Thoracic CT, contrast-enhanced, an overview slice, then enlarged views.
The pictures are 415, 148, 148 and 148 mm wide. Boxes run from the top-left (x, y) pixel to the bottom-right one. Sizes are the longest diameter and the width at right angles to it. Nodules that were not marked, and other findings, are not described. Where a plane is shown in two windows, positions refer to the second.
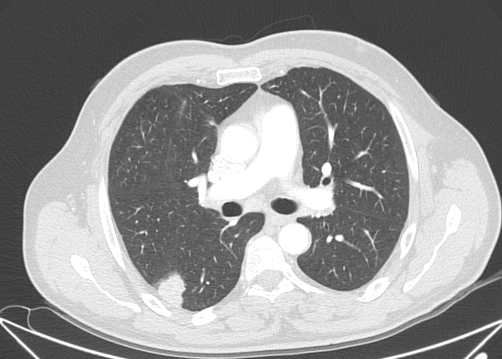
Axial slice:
A solid nodule is seen in the right mid lung, posterior, against the costal pleura; it measures about 2.9 x 2.5 cm on this slice. Location on the image: (156, 274) to (186, 308).
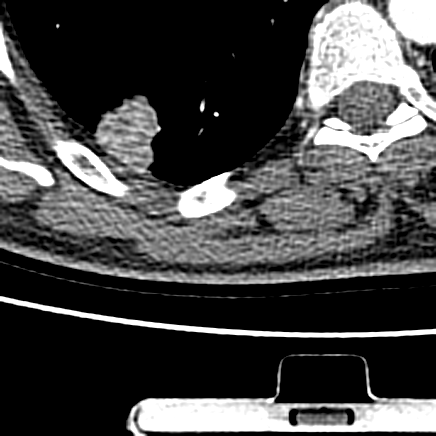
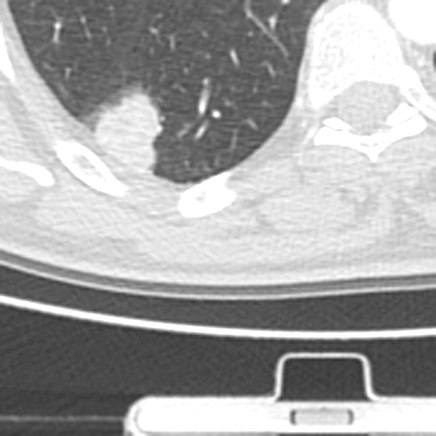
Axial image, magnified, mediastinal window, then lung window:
There is a solid nodule in the lung, abutting the pleura, measuring about 2.9 x 2.5 cm. It is of soft-tissue attenuation, about 50 HU. Location on the image: (91, 93) to (165, 177).
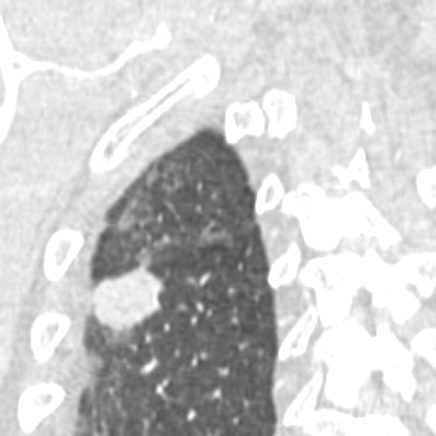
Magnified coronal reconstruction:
This plane shows a solid nodule of about 2.6 x 1.9 cm in the lung. Location on the image: (92, 271) to (163, 329).
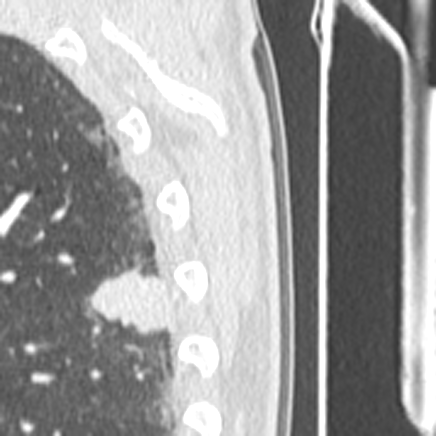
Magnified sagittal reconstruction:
A solid nodule is seen in the lung; it measures about 2.8 x 2.1 cm on this plane. Location on the image: (91, 271) to (167, 335).
IMPRESSION: Solid nodule in the right mid lung. It measures 2.9 x 2.5 cm on its widest slice and 22 mm from top to bottom, volume about 6.2 mL.